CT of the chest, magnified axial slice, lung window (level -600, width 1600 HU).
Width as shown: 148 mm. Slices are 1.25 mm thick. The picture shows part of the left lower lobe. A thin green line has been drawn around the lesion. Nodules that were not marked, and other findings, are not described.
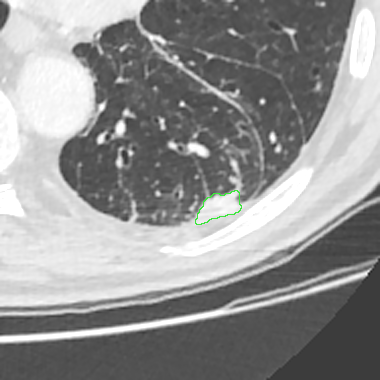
- Findings: This slice shows a solid lesion of about 19 by 10 mm in the left lower lobe.